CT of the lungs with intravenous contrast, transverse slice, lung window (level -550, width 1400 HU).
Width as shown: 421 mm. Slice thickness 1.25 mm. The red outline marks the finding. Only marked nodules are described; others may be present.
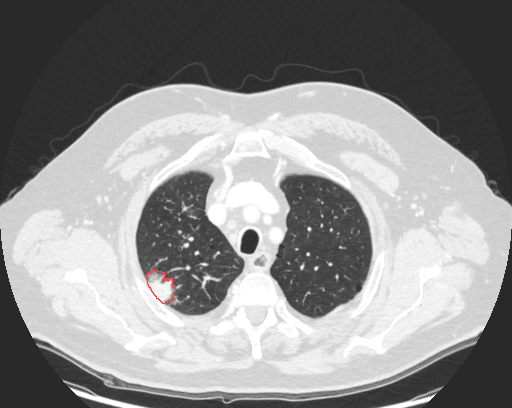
On this image: Solid lung nodule in the right upper zone, posterior, in contact with the chest wall pleura, about 28 x 19 mm.